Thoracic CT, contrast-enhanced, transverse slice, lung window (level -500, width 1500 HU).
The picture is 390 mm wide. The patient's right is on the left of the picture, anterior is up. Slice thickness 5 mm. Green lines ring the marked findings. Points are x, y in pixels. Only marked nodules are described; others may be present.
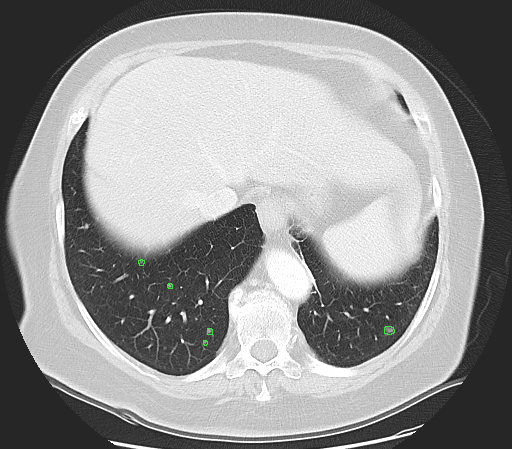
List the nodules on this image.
There are five pulmonary nodules on this slice. (1) 0.4 x 0.4 cm nodule in the lower zone of the right lung, at (141, 262). (2) 0.3 x 0.3 cm nodule in the right lower zone, away from the chest wall, at (170, 286). (3) 0.3 x 0.2 cm nodule in the right lower zone, posterior, surrounded by aerated lung, at (205, 342). (4) 0.4 x 0.4 cm nodule in the right lower zone, posteriorly, away from the chest wall, at (209, 330). (5) Nodule, 0.7 x 0.5 cm, in the lower zone of the left lung, posterior, close to the pleura, at (389, 330).